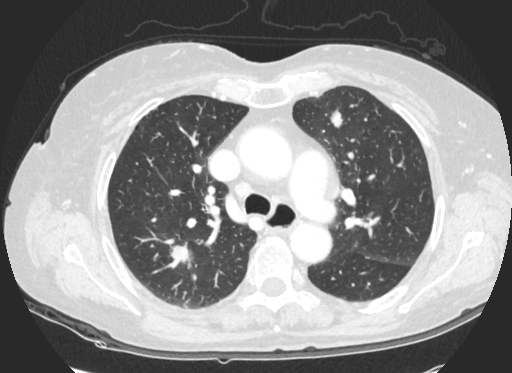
Chest CT, contrast-enhanced, series of seven axial images, cranial to caudal, lung window (level -550, width 1400 HU).
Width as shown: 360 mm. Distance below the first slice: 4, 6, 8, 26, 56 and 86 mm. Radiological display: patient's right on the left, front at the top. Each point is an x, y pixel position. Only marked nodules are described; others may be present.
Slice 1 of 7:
This slice shows two pulmonary nodules. (1) Solid nodule, 15 x 14 mm, in the right lung, posterior, at (180, 253). (2) Solid nodule, 12 x 9 mm, in the left upper zone, anterior, surrounded by aerated lung, at (336, 119).
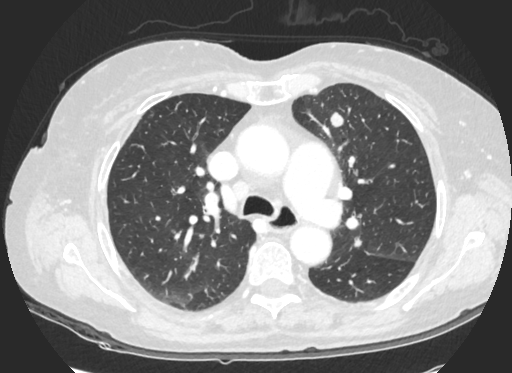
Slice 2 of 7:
This slice shows two pulmonary nodules. (1) Solid nodule, 12 x 10 mm, in the upper zone of the left lung, anteriorly, surrounded by aerated lung, at (337, 119). (2) 7 x 5 mm nodule in the upper zone of the left lung, posterior, away from the chest wall, at (358, 244).
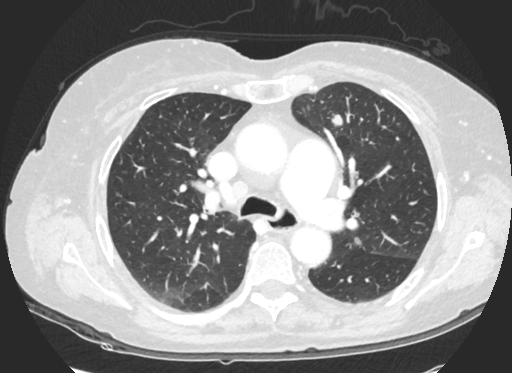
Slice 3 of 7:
This slice shows two pulmonary nodules. (1) Solid nodule, 9 mm, in the left upper zone, anterior, at (337, 120). (2) Nodule, 6 x 4 mm, in the left upper lung, posterior, at (357, 240).
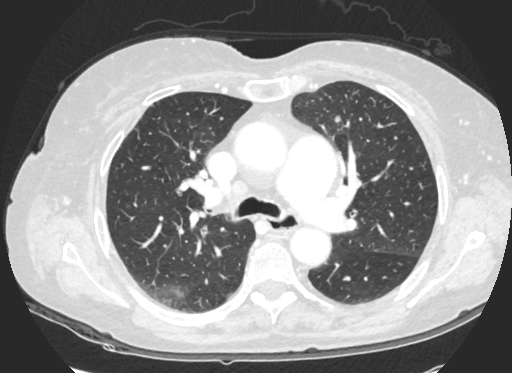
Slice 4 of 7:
A solid nodule is seen in the left upper zone, anteriorly; it measures about 6 x 4 mm on this slice. It is larger on the slices above. It lies at (338, 118).
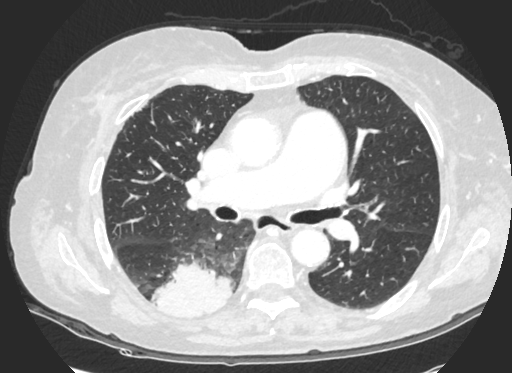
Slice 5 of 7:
There is a solid mass in the mid zone of the right lung, posteriorly, measuring about 60 x 41 mm. It lies at (193, 293).
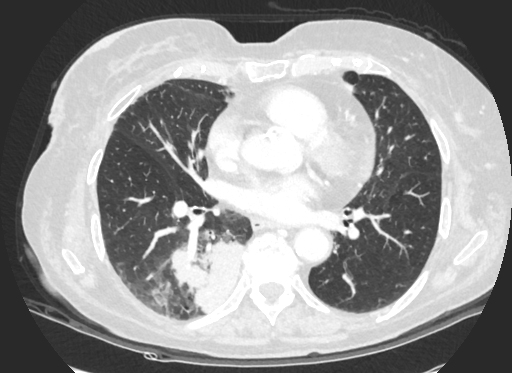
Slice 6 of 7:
There is a solid mass in the right mid lung, posterior, measuring about 57 x 49 mm. Location on the image: (211, 279).
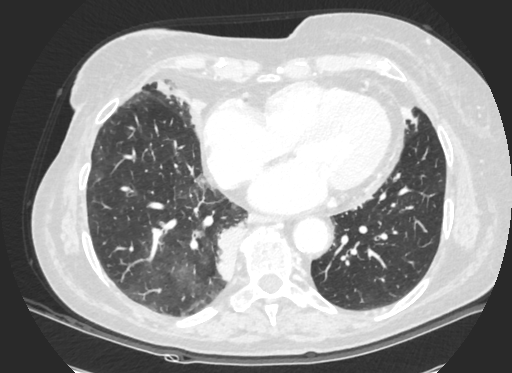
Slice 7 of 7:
Solid mass in the right mid lung, posteriorly, about 44 x 19 mm. Location on the image: (229, 240).
IMPRESSION: These slices show multiple lesions in both lungs.